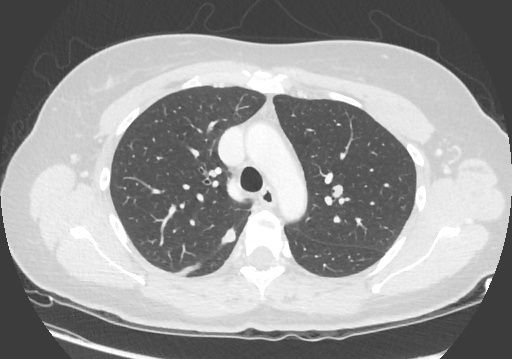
CT of the chest, contrast-enhanced, an overview slice, then enlarged views.
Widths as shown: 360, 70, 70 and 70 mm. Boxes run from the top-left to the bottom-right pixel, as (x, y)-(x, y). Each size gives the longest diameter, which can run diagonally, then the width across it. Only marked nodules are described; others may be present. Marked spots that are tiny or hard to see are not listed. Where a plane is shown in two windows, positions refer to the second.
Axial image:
There are two pulmonary nodules on this slice. (1) Solid nodule, 14 by 9 mm, in the right lung, posterior, within (222, 228)-(236, 245). (2) Nodule, 9 by 7 mm, in the left lung, away from the chest wall, within (334, 185)-(343, 197).
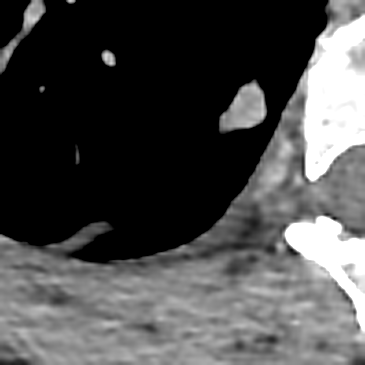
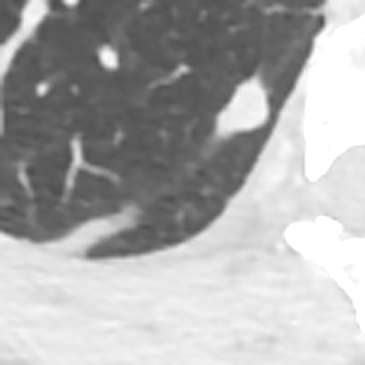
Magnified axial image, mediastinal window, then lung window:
There is an ovoid solid nodule in the right lung, measuring about 14 by 9 mm. It is of uniform soft-tissue density and hides the vessels within it. Position: (218, 77)-(272, 143).
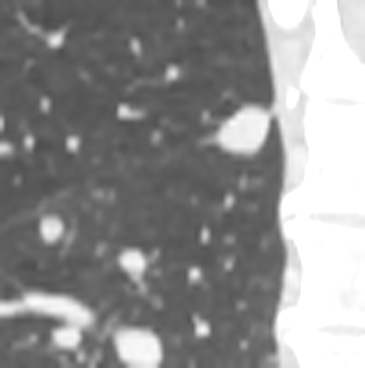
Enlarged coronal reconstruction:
This plane shows at least two nodules. (1) 5 mm nodule in the right lung, within (41, 217)-(63, 236). (2) 11 by 9 mm solid nodule in the right lung, within (223, 105)-(272, 157).
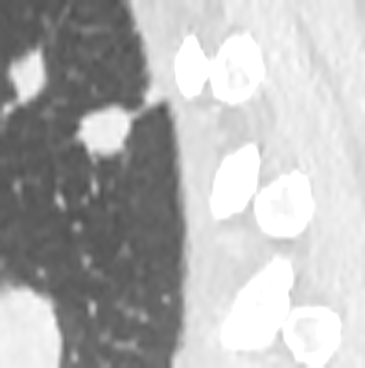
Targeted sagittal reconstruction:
At least two nodules are seen on this plane. (1) Solid nodule, 9 by 7 mm, in the right lung, within (10, 53)-(45, 98). (2) 12 by 10 mm solid nodule in the right lung, within (81, 105)-(136, 157).
IMPRESSION: Multiple pulmonary nodules in both lungs.